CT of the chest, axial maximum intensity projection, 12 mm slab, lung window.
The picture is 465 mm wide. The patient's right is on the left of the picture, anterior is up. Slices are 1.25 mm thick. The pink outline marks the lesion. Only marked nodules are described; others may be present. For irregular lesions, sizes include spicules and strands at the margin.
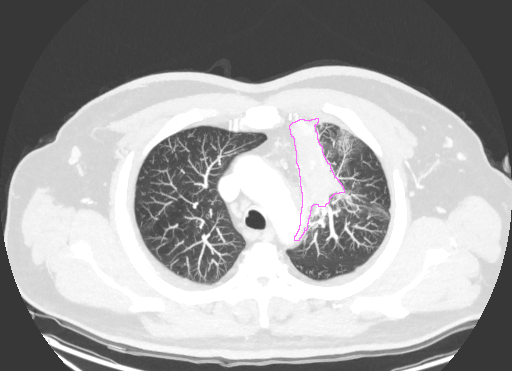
Solid lesion in the left upper lobe, about 11.1 x 5.8 cm.